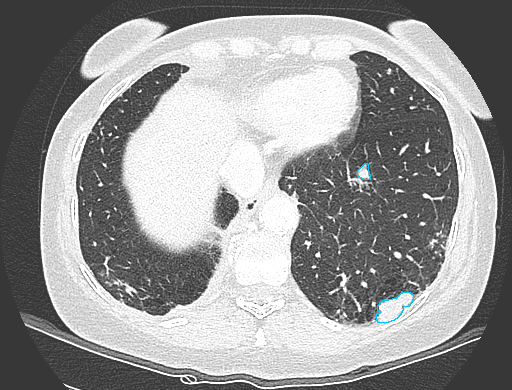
CT of the lungs, contrast-enhanced, transverse slice, lung window (level -600, width 1500 HU).
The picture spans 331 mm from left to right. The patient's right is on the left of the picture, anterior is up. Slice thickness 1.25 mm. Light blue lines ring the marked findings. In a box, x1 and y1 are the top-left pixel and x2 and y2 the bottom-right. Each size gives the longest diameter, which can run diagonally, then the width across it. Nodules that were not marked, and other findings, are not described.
On this image: Two nodules are seen on this slice. (1) Nodule, 10 x 8 mm, in the left basal zone, within x1=358 y1=164 x2=369 y2=178. (2) 28 x 14 mm solid nodule in the basal zone of the left lung, posteriorly, in contact with the chest wall pleura, within x1=377 y1=293 x2=412 y2=321.
Impression: Two pulmonary nodules in the left lung, the largest 28 mm on this slice.